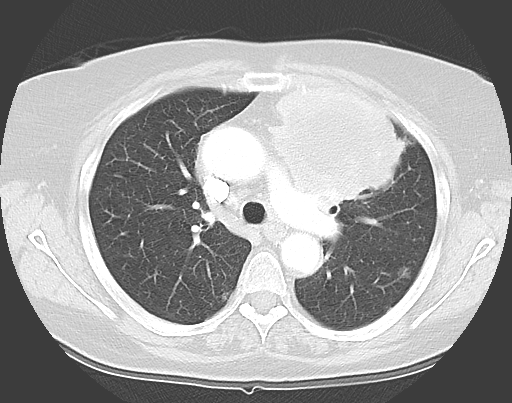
Thoracic CT, axial image, lung window.
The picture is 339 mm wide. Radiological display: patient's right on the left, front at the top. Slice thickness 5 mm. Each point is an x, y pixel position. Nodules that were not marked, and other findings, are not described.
Findings: Two lesions are seen on this slice. (1) 9.2 x 7.9 cm solid mass in the left lung, anteriorly, at (336, 146). (2) Nodule, 1.0 x 0.8 cm, in the left lung, at (403, 270).
Impression: Two pulmonary lesions in the left lung, the largest 9.2 cm on this slice.